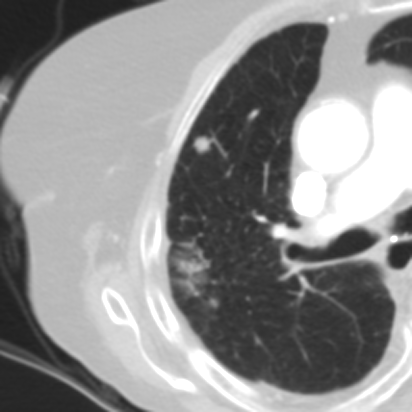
CT of the chest, series of five magnified axial images, cranial to caudal, lung window (level -450, width 1500 HU).
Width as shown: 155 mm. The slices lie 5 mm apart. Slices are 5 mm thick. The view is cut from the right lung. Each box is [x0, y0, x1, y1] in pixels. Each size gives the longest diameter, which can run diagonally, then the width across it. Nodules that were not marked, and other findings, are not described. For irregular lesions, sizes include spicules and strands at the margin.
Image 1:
There are two pulmonary nodules on this slice. (1) 2.2 x 1.5 cm solid lesion in the right lung, within [171, 239, 211, 297]. (2) Nodule, 0.6 x 0.6 cm, in the right lung, peripheral, within [194, 137, 211, 153].
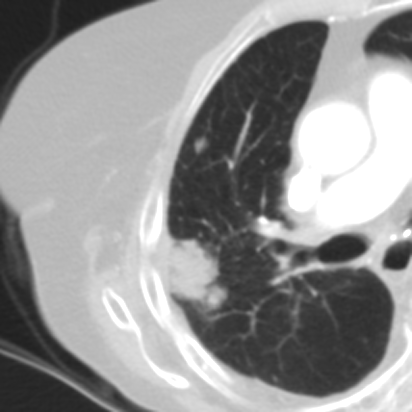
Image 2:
There are two pulmonary lesions on this slice. (1) 3.1 x 2.0 cm solid lesion in the right lung, within [171, 239, 228, 311]. (2) 0.7 x 0.5 cm nodule in the right lung, close to the pleura, within [194, 137, 207, 153].
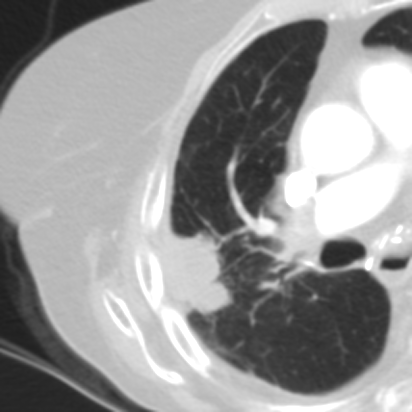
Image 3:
Solid lesion in the right lung, about 3.4 x 2.5 cm. It lies within [167, 232, 232, 315].
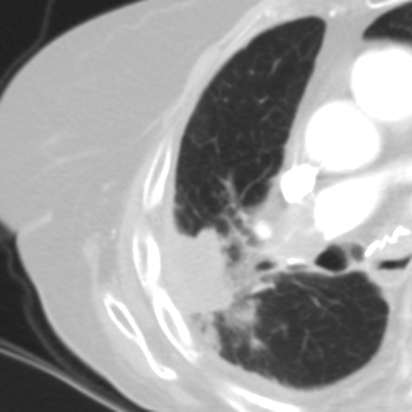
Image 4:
There is a group of merging nodules or irregular mass in the right lung, measuring about 5.6 x 3.2 cm. Its bounding box is [175, 227, 265, 349].
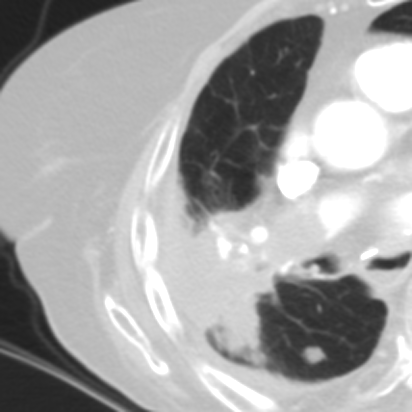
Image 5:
At least two lesions are seen on this slice. (1) Irregular mass or group of merging nodules, 8.1 x 3.2 cm, in the right lung, within [164, 170, 266, 365]. (2) Nodule, 0.6 x 0.5 cm, in the right lung, within [308, 348, 322, 361].
IMPRESSION: These slices show multiple lesions in the right lung.